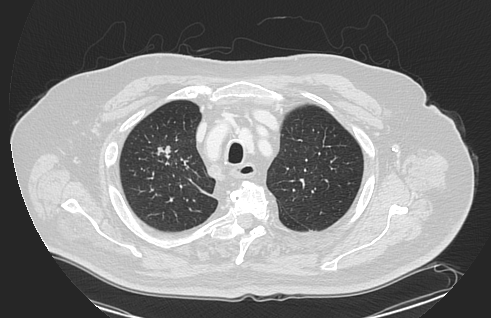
CT of the lungs, whole-chest slice followed by magnified views.
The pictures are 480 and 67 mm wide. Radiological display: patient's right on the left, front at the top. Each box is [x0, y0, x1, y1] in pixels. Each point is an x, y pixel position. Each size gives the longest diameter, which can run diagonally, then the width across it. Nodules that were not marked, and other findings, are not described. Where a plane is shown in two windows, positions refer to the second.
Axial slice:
There are two pulmonary nodules on this slice. (1) Solid lesion, 7 mm, in the right upper lobe, surrounded by aerated lung, at (161, 149). (2) Solid lesion, 8 mm, in the right upper lobe, surrounded by aerated lung, within [165, 146, 171, 154].
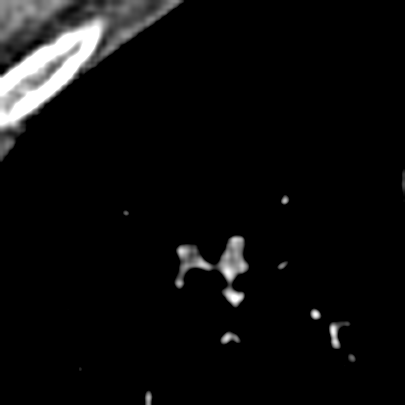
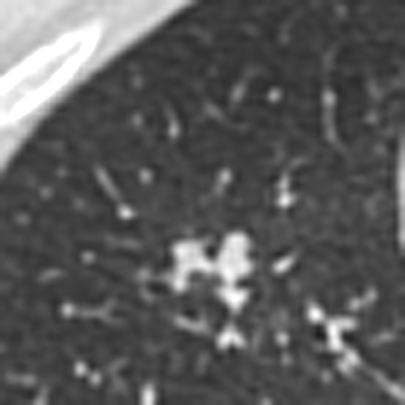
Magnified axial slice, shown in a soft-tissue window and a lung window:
Two nodules are seen on this slice. (1) 8 by 6 mm solid lesion in the right upper lobe, surrounded by aerated lung, within [176, 241, 211, 280]. (2) 8 mm solid lesion in the right upper lobe, surrounded by aerated lung, within [217, 235, 257, 286].
Conclusion: Multiple pulmonary nodules in the right lung.